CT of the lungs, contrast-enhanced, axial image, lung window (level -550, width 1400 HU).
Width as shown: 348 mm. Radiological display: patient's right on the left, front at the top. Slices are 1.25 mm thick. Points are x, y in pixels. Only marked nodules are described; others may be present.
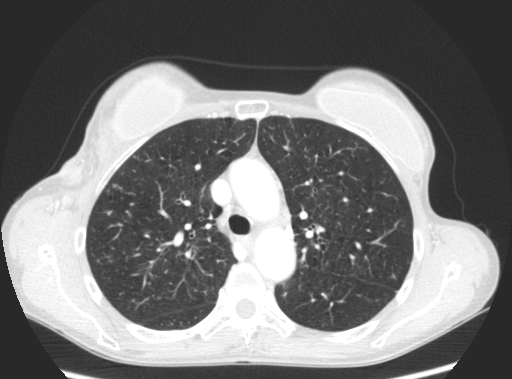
Three nodules are seen on this slice. (1) 4 mm nodule in the right upper lung, at (108, 190). (2) 5 by 3 mm nodule in the upper zone of the right lung, at (109, 213). (3) 3 mm nodule in the right upper lung, at (114, 185).